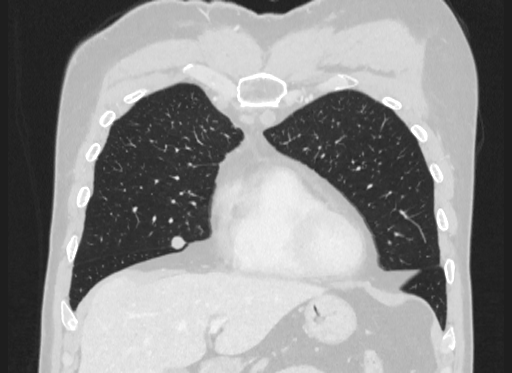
CT of the chest, contrast-enhanced, coronal reformatted image, lung window (level -450, width 1500 HU).
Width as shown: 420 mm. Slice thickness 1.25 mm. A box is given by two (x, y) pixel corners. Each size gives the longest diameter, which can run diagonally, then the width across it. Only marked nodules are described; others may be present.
{"findings": "Solid nodule in the lower zone of the right lung, about 10 x 9 mm.", "position": "(172, 238)-(183, 249).", "impression": "Right lower zone: solid nodule, 10 mm."}